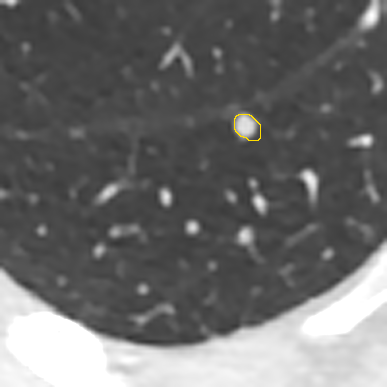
CT of the chest, magnified axial image, lung window.
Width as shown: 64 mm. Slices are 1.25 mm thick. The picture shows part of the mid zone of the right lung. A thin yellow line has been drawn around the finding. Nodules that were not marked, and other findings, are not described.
A nodule is seen in the right mid zone; it measures about 0.5 x 0.3 cm on this slice.